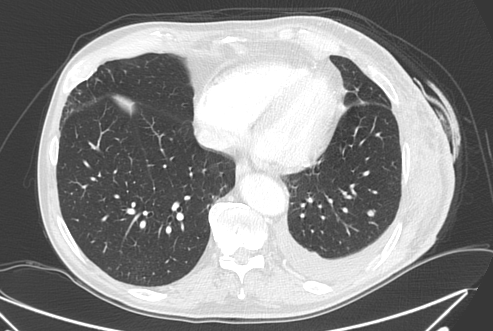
CT of the lungs, contrast-enhanced, series of six axial images, cranial to caudal, lung window.
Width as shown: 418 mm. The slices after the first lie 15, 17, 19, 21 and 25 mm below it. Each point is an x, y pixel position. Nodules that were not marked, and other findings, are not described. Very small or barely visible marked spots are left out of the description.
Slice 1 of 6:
There is a nodule in the left lower zone, posteriorly, measuring about 8 mm. Location on the image: (371, 213).
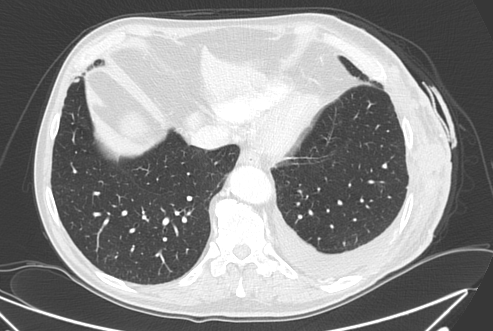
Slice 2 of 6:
A nodule is seen in the right lower lung, anterior, in contact with the chest wall pleura; it measures about 8 x 5 mm on this slice. Location on the image: (78, 80).
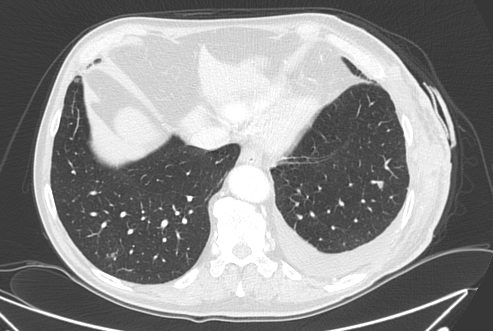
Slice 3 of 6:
At least two nodules are seen on this slice. (1) 6 mm nodule in the right lower zone, posterior, at (113, 255). (2) Nodule, 6 mm, in the lower zone of the left lung, at (381, 186).
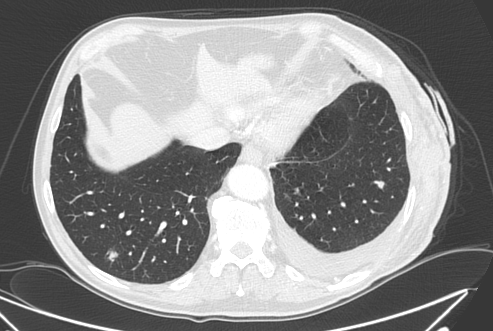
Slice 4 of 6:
Two nodules are seen on this slice. (1) 10 x 8 mm nodule in the right lower lung, posteriorly, at (113, 255). (2) 8 mm nodule in the lower zone of the left lung, surrounded by aerated lung, at (381, 184).
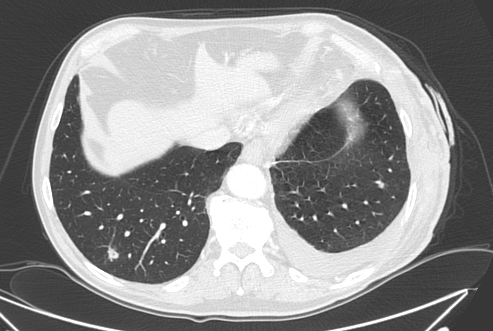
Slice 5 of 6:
This slice shows two pulmonary nodules. (1) 13 x 9 mm nodule in the right lower zone, posteriorly, at (112, 254). (2) 6 x 4 mm nodule in the lower zone of the left lung, at (382, 186).
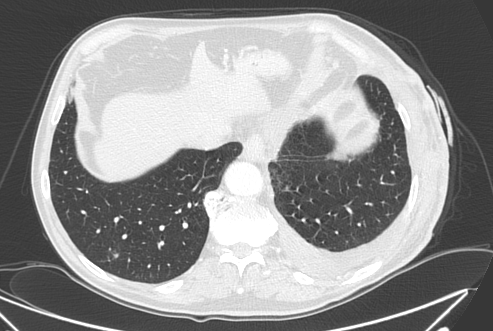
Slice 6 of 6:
A nodule is seen in the lower zone of the right lung, posteriorly; it measures about 5 mm on this slice. It is larger on the slices above. Position: (116, 256).
Conclusion: Multiple pulmonary nodules in both lungs.